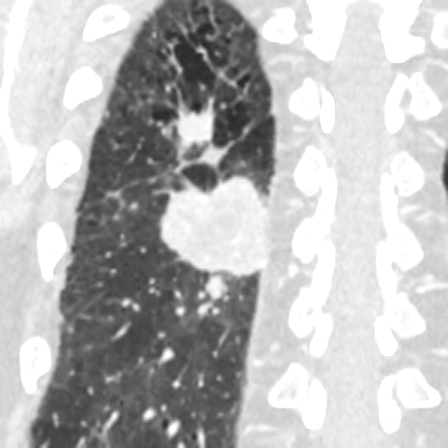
Chest CT, enlarged coronal reformat, lung window (level -550, width 1400 HU).
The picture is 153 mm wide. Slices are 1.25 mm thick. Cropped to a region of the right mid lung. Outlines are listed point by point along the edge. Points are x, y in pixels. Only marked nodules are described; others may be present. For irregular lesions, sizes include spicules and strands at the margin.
- Findings: At least two lesions are seen on this plane. (1) Cluster of touching nodules or irregular nodule, 25 by 23 mm, in the right mid zone, outline 182,109 163,132 177,135 181,151 193,145 204,150 194,158 182,158 176,171 192,163 217,166 234,142 213,142 210,111. (2) 50 by 40 mm irregular mass or group of merging nodules in the right mid lung, outline 249,176 231,176 209,190 185,184 167,195 161,241 208,273 201,315 218,309 218,298 231,300 226,274 260,271 273,250 271,210.